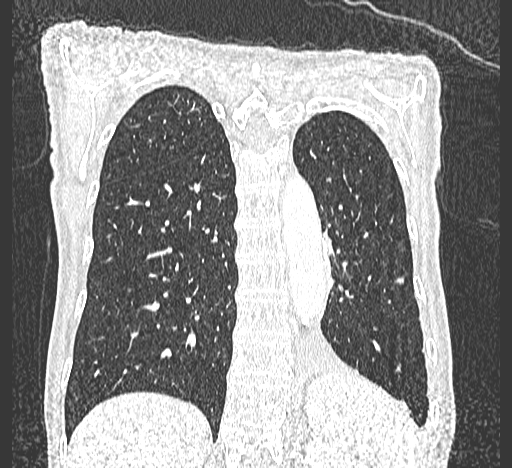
Thoracic CT, coronal reconstruction, lung window.
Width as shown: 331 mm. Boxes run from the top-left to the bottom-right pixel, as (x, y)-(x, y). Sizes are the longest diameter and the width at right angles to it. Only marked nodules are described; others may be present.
Description: This plane shows a nodule of about 0.5 x 0.5 cm in the left lung. Position: (397, 277)-(404, 283).
Summary: Left lung: nodule, mean diameter 0.5 cm.